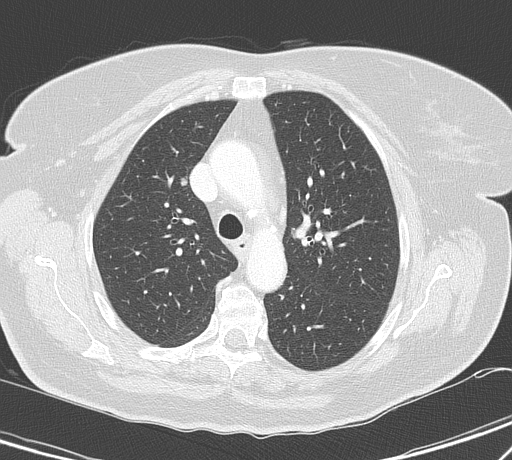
Thoracic CT, axial slice, lung window settings.
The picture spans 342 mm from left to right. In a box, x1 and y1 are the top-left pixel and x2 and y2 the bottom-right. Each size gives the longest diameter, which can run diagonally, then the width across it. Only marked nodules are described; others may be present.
{"findings": "Nodule in the upper zone of the right lung, about 0.6 x 0.5 cm.", "position": "x1=181 y1=178 x2=188 y2=186."}